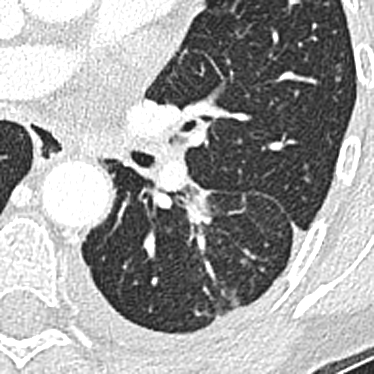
Thoracic CT, six enlarged axial slices from top to bottom, lung window.
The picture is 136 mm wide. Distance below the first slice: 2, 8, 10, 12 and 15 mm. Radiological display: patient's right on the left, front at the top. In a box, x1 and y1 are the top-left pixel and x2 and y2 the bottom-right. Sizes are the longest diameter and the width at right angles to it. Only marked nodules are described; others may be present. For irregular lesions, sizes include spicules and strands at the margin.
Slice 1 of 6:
Nodule in the lung, about 10 by 9 mm. Its bounding box is x1=188 y1=196 x2=210 y2=222.
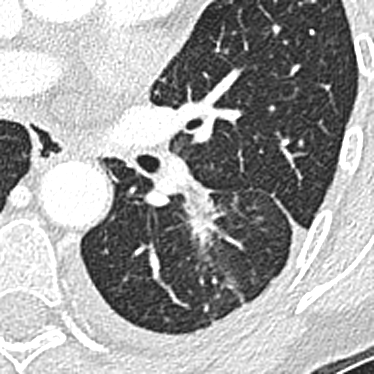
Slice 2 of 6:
This slice shows a nodule of about 21 by 11 mm in the lung. Location on the image: x1=186 y1=188 x2=216 y2=245.
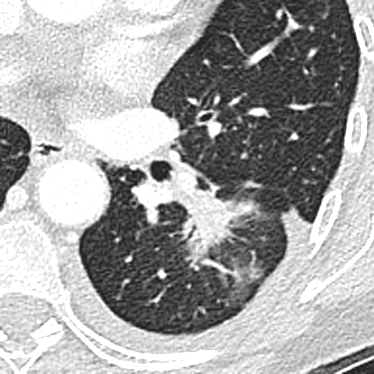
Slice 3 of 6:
This slice shows a nodule of about 28 by 18 mm in the lung. Position: x1=174 y1=184 x2=233 y2=257.
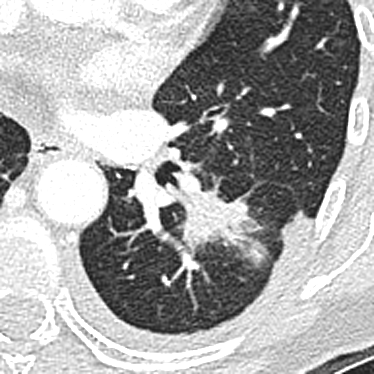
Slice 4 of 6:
A group of merging nodules or irregular mass is seen in the lung; it measures about 32 by 25 mm on this slice. Position: x1=173 y1=190 x2=251 y2=247.
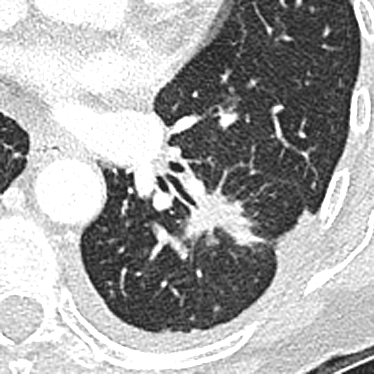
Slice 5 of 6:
There is a cluster of touching nodules or irregular nodule in the lung, measuring about 27 by 19 mm. Location on the image: x1=186 y1=195 x2=258 y2=245.
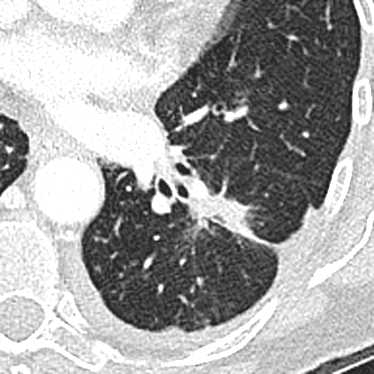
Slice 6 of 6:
This slice shows an irregular nodule or cluster of touching nodules of about 26 by 12 mm in the lung. Location on the image: x1=190 y1=198 x2=253 y2=235.
Conclusion: Mass in the lung, up to 32 mm on these images.